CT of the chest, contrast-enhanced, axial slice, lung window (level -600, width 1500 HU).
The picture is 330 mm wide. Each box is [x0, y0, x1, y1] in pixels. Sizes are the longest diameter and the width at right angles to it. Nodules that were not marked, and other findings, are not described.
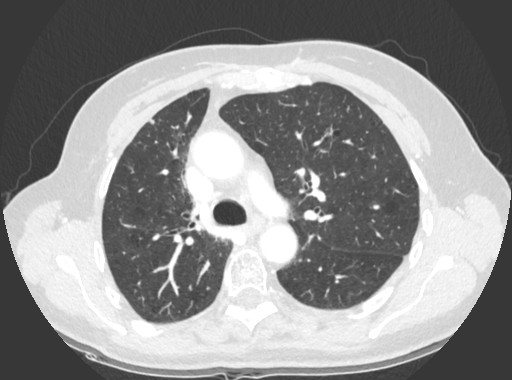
Findings: This slice shows a nodule of about 5 mm in the right upper zone, anterior, abutting the pleura. Position: [149, 118, 155, 125].
Summary: Right upper lung: nodule, 5 mm in average diameter.